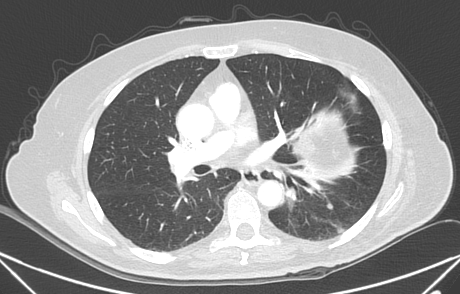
CT of the lungs with intravenous contrast, axial slice, lung window (level -600, width 1600 HU).
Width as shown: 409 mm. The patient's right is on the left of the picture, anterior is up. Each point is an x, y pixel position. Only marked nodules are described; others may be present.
Findings: Solid nodule in the left lung, posteriorly, surrounded by aerated lung, about 6 mm. It lies at (330, 206).
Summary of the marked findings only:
Left lung: solid nodule, 6 mm.